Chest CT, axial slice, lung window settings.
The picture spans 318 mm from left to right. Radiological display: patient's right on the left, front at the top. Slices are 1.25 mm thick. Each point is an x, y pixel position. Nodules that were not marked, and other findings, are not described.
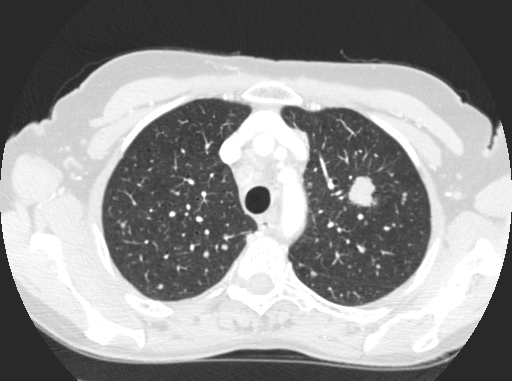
There are two pulmonary nodules on this slice. (1) Nodule, 0.4 x 0.3 cm, in the right upper zone, posteriorly, peripheral, at (159, 286). (2) 1.9 x 1.6 cm solid nodule in the upper zone of the left lung, away from the chest wall, at (361, 192).